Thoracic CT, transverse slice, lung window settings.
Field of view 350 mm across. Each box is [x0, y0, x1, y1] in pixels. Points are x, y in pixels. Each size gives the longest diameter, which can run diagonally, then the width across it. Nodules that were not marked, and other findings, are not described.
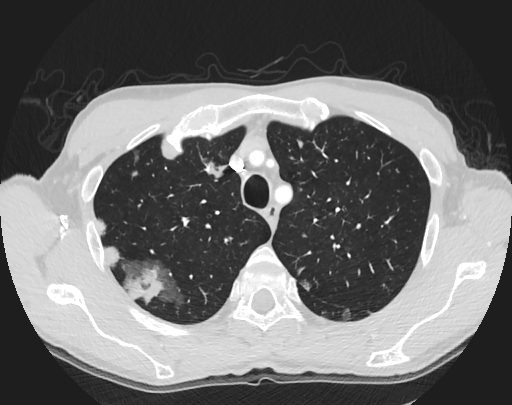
On this image: At least seven lesions are seen on this slice. (1) 17 by 11 mm part-solid nodule in the upper zone of the right lung, posterior, in contact with the chest wall pleura, within [103, 246, 120, 268]. (2) 5 by 3 mm nodule in the upper zone of the right lung, anterior, at (135, 173). (3) 51 by 32 mm part-solid mass in the right upper lung, posterior, against the costal pleura, within [120, 260, 184, 307]. (4) Cluster of touching nodules or irregular nodule, 15 by 14 mm, in the right upper zone, anterior, away from the chest wall, within [206, 162, 226, 182]. (5) Nodule, 6 by 3 mm, in the upper zone of the left lung, anteriorly, at (300, 143). (6) 10 by 5 mm nodule in the left upper zone, posterior, within [299, 279, 310, 291]. (7) 9 by 7 mm nodule in the left upper lung, posterior, within [342, 308, 350, 320].
Impression: Multiple pulmonary lesions in both lungs, up to 51 mm here.